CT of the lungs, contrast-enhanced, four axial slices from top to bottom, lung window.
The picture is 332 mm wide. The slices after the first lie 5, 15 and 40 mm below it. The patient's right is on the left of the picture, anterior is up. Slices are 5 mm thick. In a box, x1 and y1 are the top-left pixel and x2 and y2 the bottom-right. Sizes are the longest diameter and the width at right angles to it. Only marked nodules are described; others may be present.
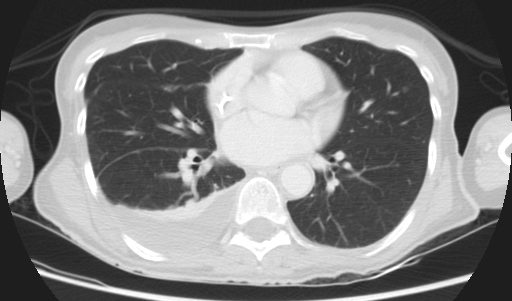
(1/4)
Pulmonary nodule in the left lung, anteriorly, about 5 mm. Location on the image: x1=402 y1=87 x2=409 y2=93.
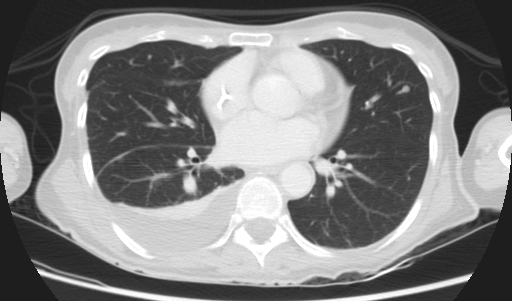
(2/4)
A pulmonary nodule is seen in the left lung, anterior; it measures about 6 mm on this slice. Location on the image: x1=402 y1=85 x2=409 y2=92.
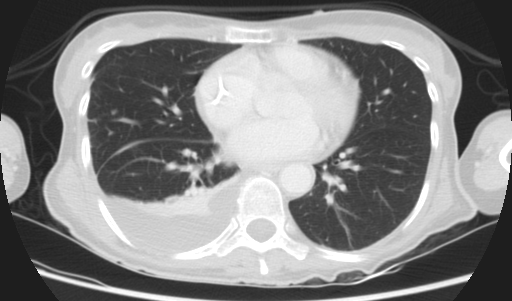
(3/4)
No marked nodule on this slice.
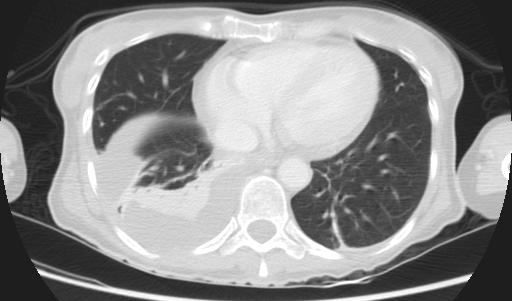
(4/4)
A solid lesion is seen in the right lung, posteriorly; it measures about 37 x 29 mm on this slice. It lies within x1=97 y1=153 x2=140 y2=207.
Impression: Two lesions are seen on these slices, one in each lung.